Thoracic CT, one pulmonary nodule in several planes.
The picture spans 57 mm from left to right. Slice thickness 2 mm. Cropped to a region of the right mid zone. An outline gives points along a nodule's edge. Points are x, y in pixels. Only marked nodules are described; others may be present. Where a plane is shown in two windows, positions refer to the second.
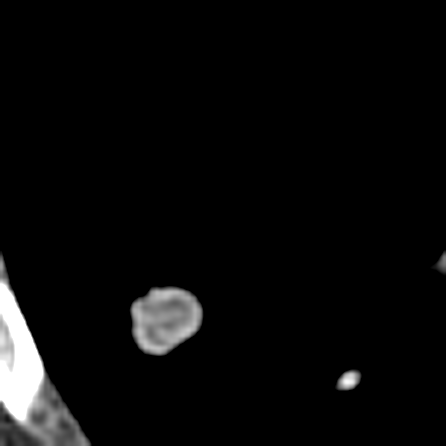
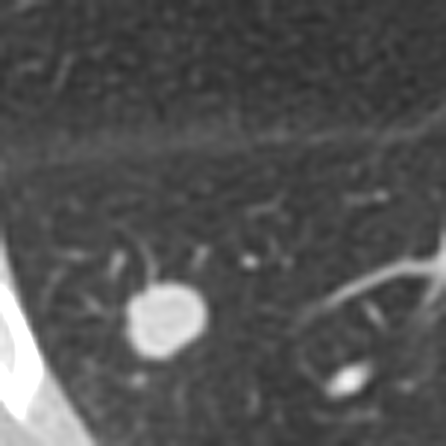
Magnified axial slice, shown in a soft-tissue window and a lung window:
This slice shows a round solid pulmonary nodule of about 12 x 10 mm in the right mid lung, subpleural. It is of soft-tissue attenuation, about 30 HU. Its edge follows 138,288 123,322 125,339 145,357 184,356 209,326 209,307 178,288.
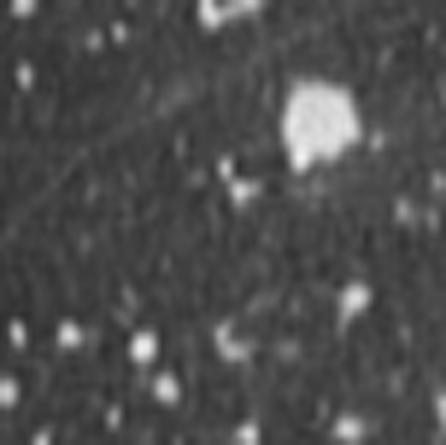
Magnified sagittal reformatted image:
This plane shows a solid pulmonary nodule of about 11 x 10 mm in the right mid lung. Its edge follows 292,97 288,133 297,154 335,155 361,144 356,99 343,87 304,86.
Conclusion: Solid pulmonary nodule in the right mid zone. It measures 12 x 10 mm on its widest slice and 9 mm from top to bottom, volume about 550 mm³.